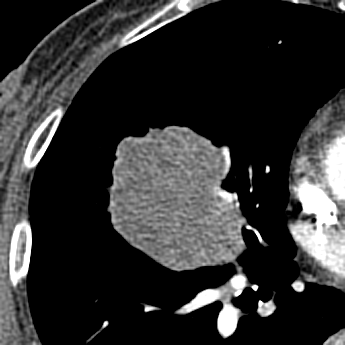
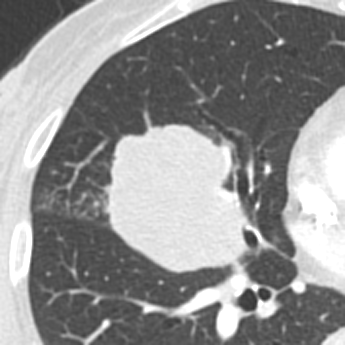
CT of the chest, axial image, magnified, shown in a soft-tissue window and a lung window.
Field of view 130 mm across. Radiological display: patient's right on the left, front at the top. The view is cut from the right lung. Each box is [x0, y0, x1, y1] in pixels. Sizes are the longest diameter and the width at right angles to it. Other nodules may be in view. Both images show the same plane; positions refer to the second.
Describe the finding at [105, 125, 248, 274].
Solid mass in the right lung, about 64 x 52 mm. It is of uniform soft-tissue density and hides the vessels within it. On the soft-tissue window it remains visible, about 30 HU.